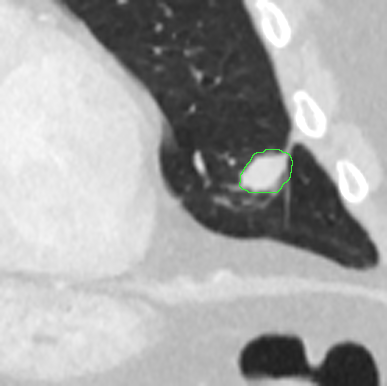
Chest CT, enlarged coronal reconstruction, lung window (level -450, width 1500 HU).
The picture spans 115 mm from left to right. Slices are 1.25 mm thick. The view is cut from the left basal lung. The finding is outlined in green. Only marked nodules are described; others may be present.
This plane shows a solid pulmonary nodule of about 1.7 x 1.2 cm in the basal zone of the left lung. It is of uniform soft-tissue density and hides the vessels within it.